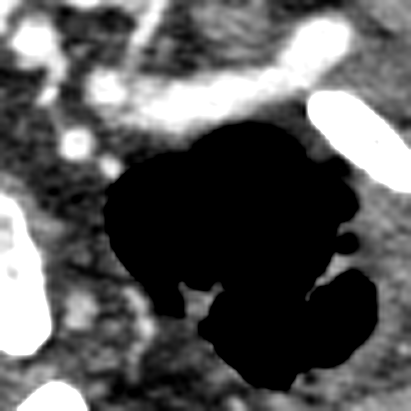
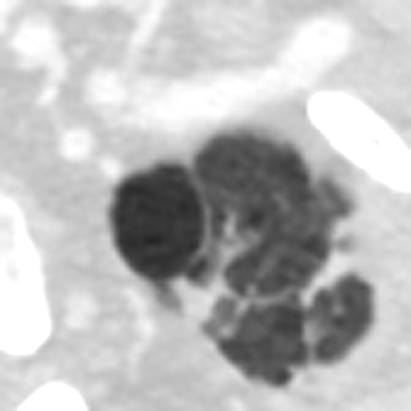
Thoracic CT, targeted axial image, mediastinal window, then lung window.
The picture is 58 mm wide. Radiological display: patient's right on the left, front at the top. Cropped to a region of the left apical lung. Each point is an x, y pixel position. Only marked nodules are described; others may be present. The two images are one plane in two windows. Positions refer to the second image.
- Findings: A cluster of touching nodules or irregular nodule is seen in the left apical zone; it measures about 10 x 8 mm on this slice.
- Appearance: It is dense throughout, with no ground-glass part.
- Position: (200, 306).